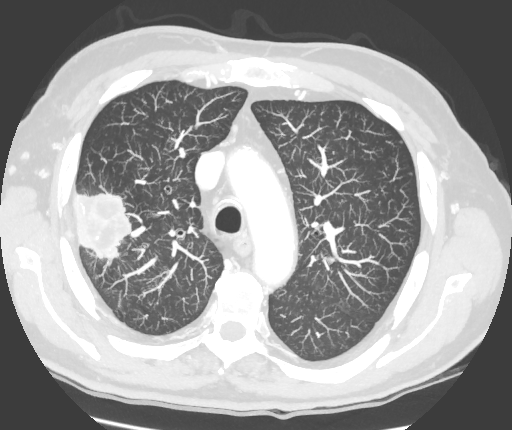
CT of the chest with intravenous contrast, axial maximum intensity projection, 9 mm slab, lung window.
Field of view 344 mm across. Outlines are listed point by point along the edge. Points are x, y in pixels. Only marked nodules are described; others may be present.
A solid mass is seen in the right upper lobe; it measures about 5.6 x 4.0 cm on this projection. Outline: 76,191 79,245 85,251 91,250 94,257 104,259 109,267 122,256 118,248 123,239 132,234 133,223 125,213 125,201 105,189 93,195.